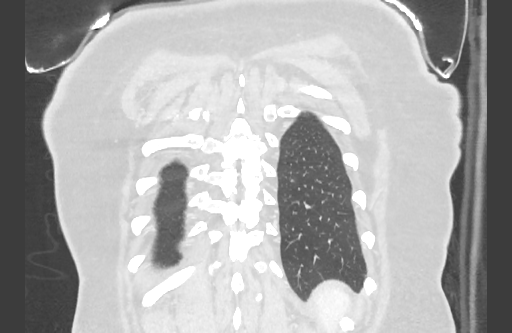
Chest CT, contrast-enhanced, coronal reformat, lung window.
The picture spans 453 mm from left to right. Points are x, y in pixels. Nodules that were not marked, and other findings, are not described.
On this image: A nodule is seen in the left lower lung; it measures about 0.5 x 0.4 cm on this plane. It lies at (307, 206).